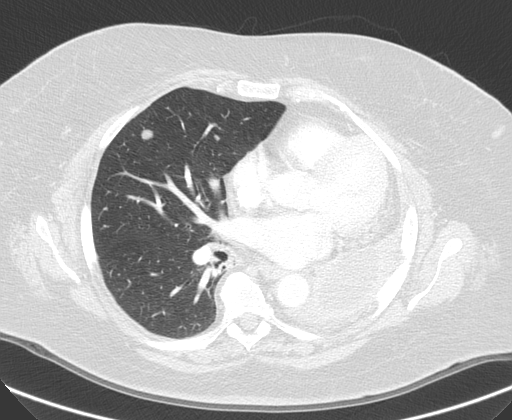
CT of the lungs, series of six axial images, cranial to caudal, lung window.
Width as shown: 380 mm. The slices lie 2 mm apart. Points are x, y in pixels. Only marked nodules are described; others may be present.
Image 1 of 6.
This slice shows a solid nodule of about 0.9 x 0.9 cm in the right lung, anterior. Position: (147, 134).
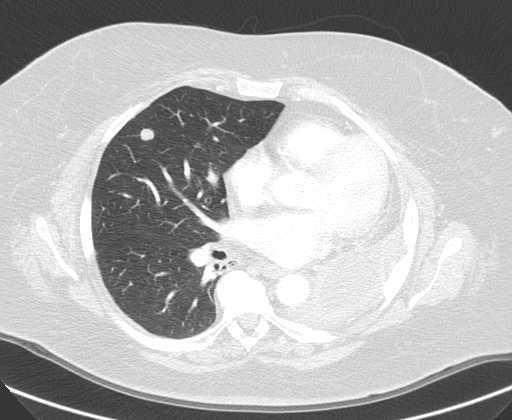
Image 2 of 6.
At this level it is about 1.1 x 1.0 cm. Position: (147, 134).
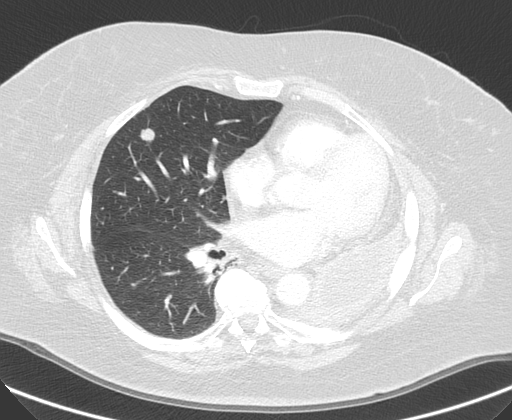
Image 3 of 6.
It measures about 1.3 x 1.0 cm on this slice. It is dense throughout, with no ground-glass part. Position: (147, 135).
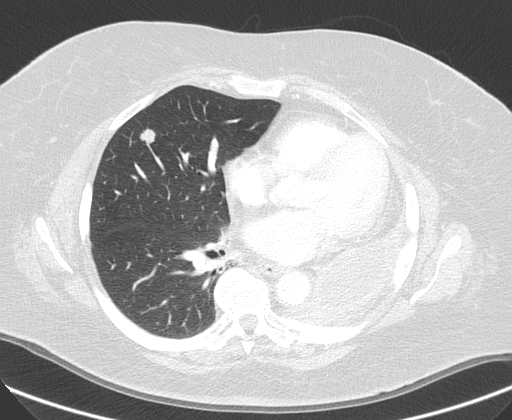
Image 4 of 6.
About 1.2 x 1.1 cm here. This is its widest level. It lies at (148, 136).
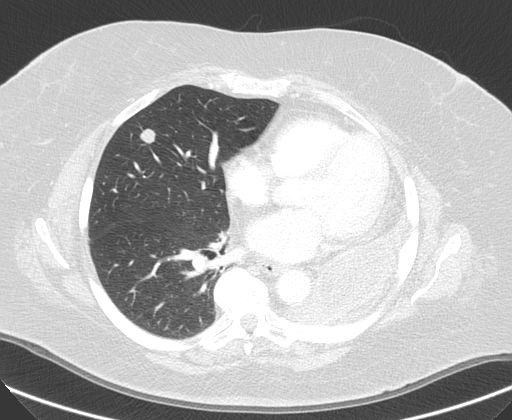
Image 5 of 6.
The nodule measures about 1.3 x 1.2 cm here. Position: (148, 136).
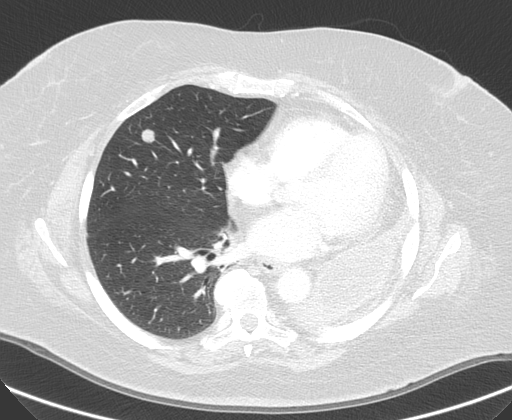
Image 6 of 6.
The nodule measures about 1.2 x 1.1 cm here. It lies at (148, 136).
Summary: Solid nodule in the right lung. It is 1.3 x 1.2 cm at its widest and spans 15 mm craniocaudally.